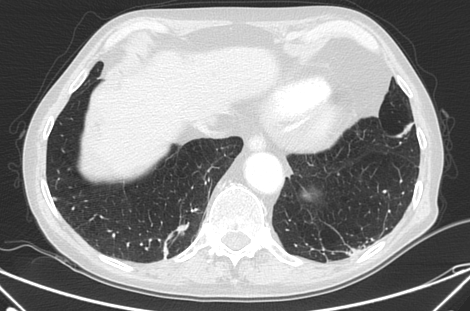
Chest CT, series of seven axial images, cranial to caudal, lung window.
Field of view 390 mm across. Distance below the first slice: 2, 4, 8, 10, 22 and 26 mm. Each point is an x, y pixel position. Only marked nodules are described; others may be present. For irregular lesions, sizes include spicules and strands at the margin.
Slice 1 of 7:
This slice shows at least three nodules. (1) Nodule, 3 mm, in the right lower lung, at (55, 199). (2) Nodule, 11 by 7 mm, in the right lower lung, posteriorly, at (182, 228). (3) Irregular nodule or cluster of touching nodules, 10 by 5 mm, in the left lower lobe, posterior, at (354, 251).
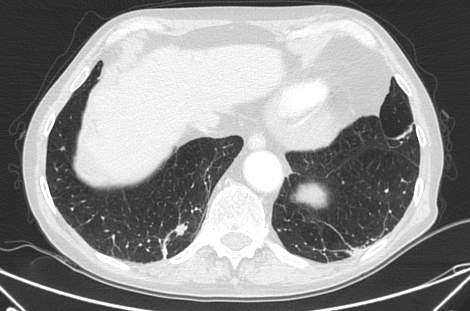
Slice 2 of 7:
This slice shows two pulmonary nodules. (1) 11 by 9 mm nodule in the right lower zone, posterior, at (181, 229). (2) 11 by 6 mm solid nodule in the left lower lobe, posteriorly, at (357, 251).
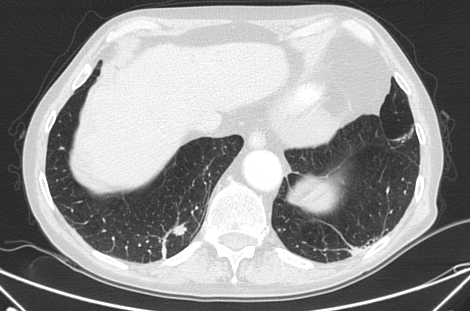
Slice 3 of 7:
There are two pulmonary nodules on this slice. (1) Nodule, 14 by 10 mm, in the right lower lung, posterior, at (180, 230). (2) 12 by 7 mm solid nodule in the left lower lobe, posterior, at (354, 251).
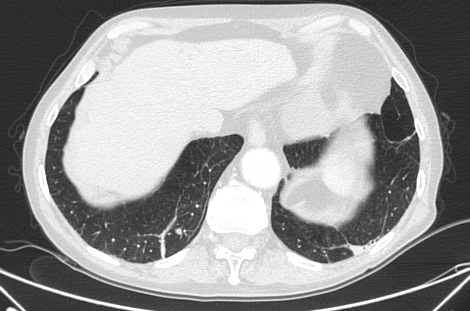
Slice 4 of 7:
This slice shows two pulmonary nodules. (1) 7 by 5 mm nodule in the right lower lung, posteriorly, at (179, 232). (2) 12 by 8 mm solid nodule in the left lower lobe, posterior, at (355, 249).
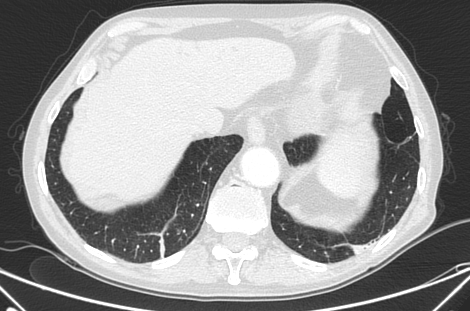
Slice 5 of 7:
Solid nodule in the left lower lobe, posteriorly, against the costal pleura, about 14 by 8 mm. It is of uniform soft-tissue density and hides the vessels within it. Position: (356, 249).
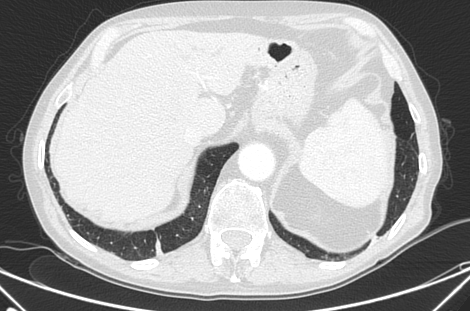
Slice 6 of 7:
This slice shows a band-like opacity of about 17 by 5 mm in the left lower lobe, posteriorly. It is larger on the slices above. Location on the image: (375, 239).
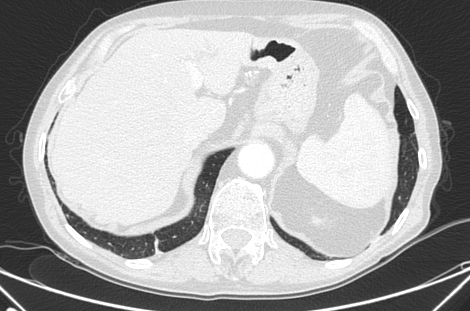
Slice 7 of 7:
A solid nodule is seen in the left lower lobe, posteriorly; it measures about 13 by 3 mm on this slice. This slice passes near its lower edge. Position: (377, 238).
Conclusion: Multiple pulmonary nodules in both lungs.